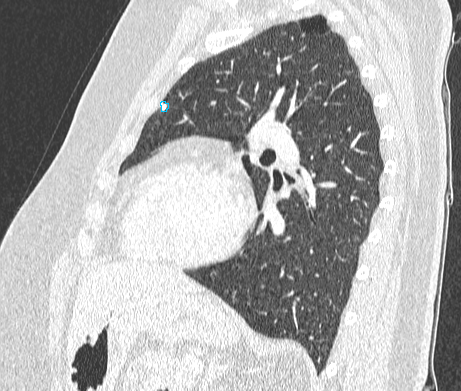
CT of the lungs, sagittal reconstruction, lung window.
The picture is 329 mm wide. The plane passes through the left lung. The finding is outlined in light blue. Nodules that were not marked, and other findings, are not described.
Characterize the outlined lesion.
This plane shows a nodule of about 0.6 x 0.5 cm in the left upper lobe, anterior.